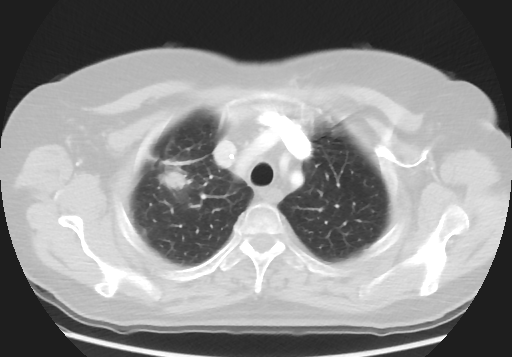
Thoracic CT with intravenous contrast, axial image, lung window.
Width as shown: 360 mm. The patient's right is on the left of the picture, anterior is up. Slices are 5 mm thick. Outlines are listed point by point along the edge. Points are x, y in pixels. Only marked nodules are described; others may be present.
This slice shows a solid nodule of about 1.5 x 1.2 cm in the right upper lobe. Its edge follows (165, 177) (165, 181) (171, 186) (174, 187) (179, 185) (181, 187) (184, 184) (183, 178) (185, 175) (183, 176) (176, 172) (172, 172).